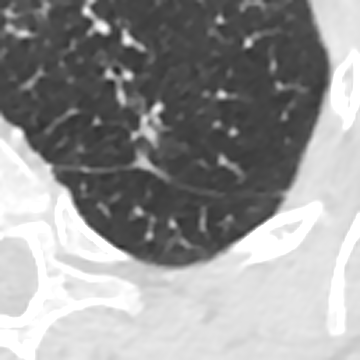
CT of the chest, magnified axial slice, lung window.
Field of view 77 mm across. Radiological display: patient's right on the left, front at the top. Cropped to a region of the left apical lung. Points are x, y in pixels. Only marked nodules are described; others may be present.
- Findings: There are two pulmonary nodules on this slice. (1) Solid pulmonary nodule, 5 mm, in the left apical zone, at (144, 161). (2) Solid pulmonary nodule, 6 by 3 mm, in the apical zone of the left lung, at (153, 138).